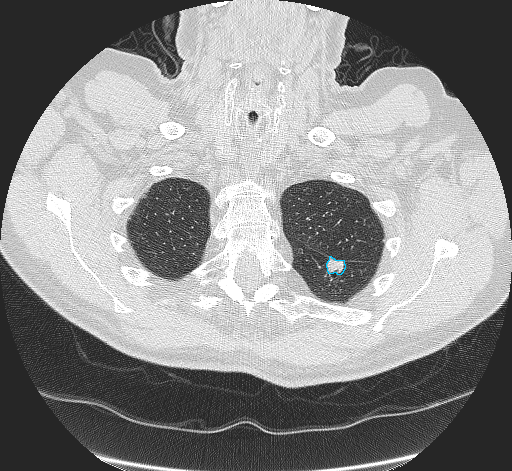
Thoracic CT, axial image, lung window settings.
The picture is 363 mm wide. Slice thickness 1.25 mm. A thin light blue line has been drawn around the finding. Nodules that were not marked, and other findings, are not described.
Findings: Solid nodule in the left lung, away from the chest wall, about 14 by 13 mm. It is of uniform soft-tissue density and hides the vessels within it.
Summary: 14 mm solid nodule in the left lung.